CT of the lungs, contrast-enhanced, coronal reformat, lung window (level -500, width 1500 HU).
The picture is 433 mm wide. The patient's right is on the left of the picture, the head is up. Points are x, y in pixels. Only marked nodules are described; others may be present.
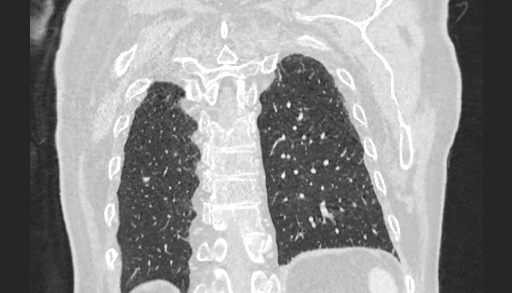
Findings: This plane shows a pulmonary nodule of about 4 mm in the right lung. Position: (146, 179).